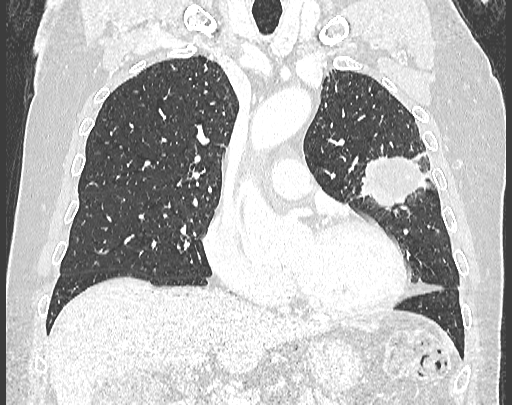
Thoracic CT, contrast-enhanced, coronal reconstruction, lung window settings.
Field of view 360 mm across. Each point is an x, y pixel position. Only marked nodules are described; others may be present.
{"findings": "There is a solid mass in the left mid lung, measuring about 58 x 38 mm.", "position": "(389, 180)."}